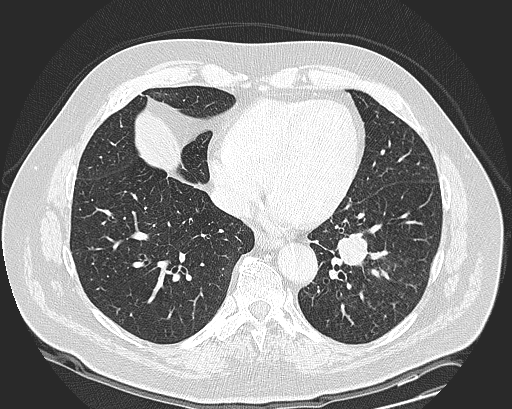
CT of the chest with intravenous contrast, transverse slice, lung window (level -550, width 1400 HU).
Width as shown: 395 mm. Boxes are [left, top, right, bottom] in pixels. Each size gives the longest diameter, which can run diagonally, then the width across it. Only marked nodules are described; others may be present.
FINDINGS: Solid mass in the left lung, about 2.4 x 2.2 cm. Its bounding box is [339, 236, 367, 264].